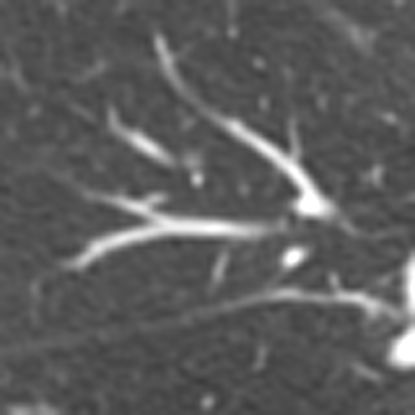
Thoracic CT, series of three enlarged axial images, cranial to caudal, lung window settings.
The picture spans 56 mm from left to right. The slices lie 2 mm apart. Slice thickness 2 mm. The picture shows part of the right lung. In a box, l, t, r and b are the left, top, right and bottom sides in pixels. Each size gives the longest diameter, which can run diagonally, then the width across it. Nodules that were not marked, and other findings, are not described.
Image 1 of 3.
This slice shows a nodule of about 0.3 x 0.2 cm in the right lung. Position: l=187, t=156, r=206, b=170.
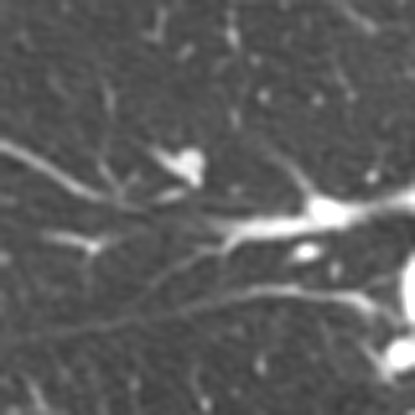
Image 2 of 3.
A nodule is seen in the right lung; it measures about 0.3 x 0.3 cm on this slice. Position: l=182, t=156, r=201, b=175.
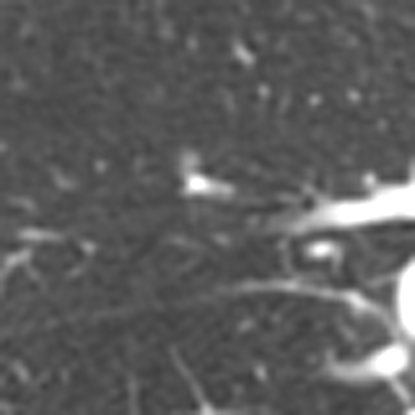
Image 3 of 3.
This slice shows a nodule of about 0.3 x 0.3 cm in the right lung. Its bounding box is l=182, t=156, r=201, b=175.
Impression: Nodule in the right lung, up to 0.3 cm on these images.